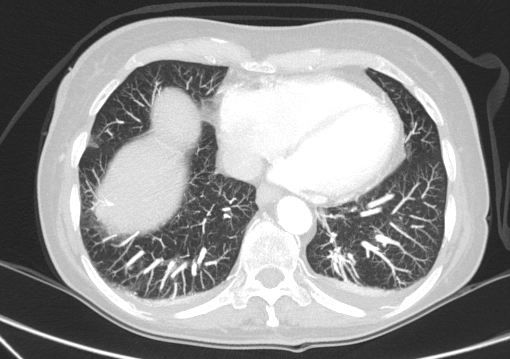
Thoracic CT, axial maximum intensity projection, 10 mm slab, lung window (level -450, width 1500 HU).
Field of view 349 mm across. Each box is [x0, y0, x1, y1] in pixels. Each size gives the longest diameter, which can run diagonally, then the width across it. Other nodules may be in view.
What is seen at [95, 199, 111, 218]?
Solid nodule in the basal zone of the right lung, about 16 x 11 mm.